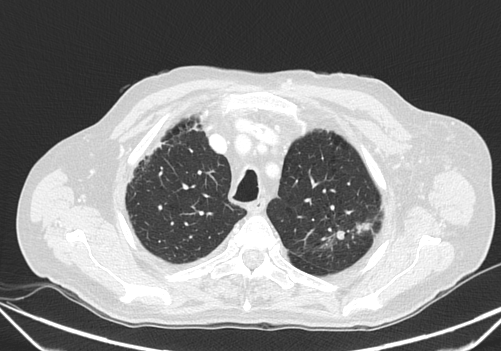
CT of the chest with intravenous contrast, transverse slice, lung window (level -550, width 1400 HU).
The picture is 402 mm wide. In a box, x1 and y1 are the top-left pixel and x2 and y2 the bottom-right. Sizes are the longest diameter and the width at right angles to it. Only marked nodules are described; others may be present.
Description: Two nodules are seen on this slice. (1) 8 mm solid nodule in the upper zone of the left lung, within x1=337 y1=231 x2=345 y2=240. (2) Nodule, 14 x 8 mm, in the left upper zone, within x1=356 y1=223 x2=372 y2=233.
Summary: Two pulmonary nodules in the left lung, the largest 14 mm on this slice.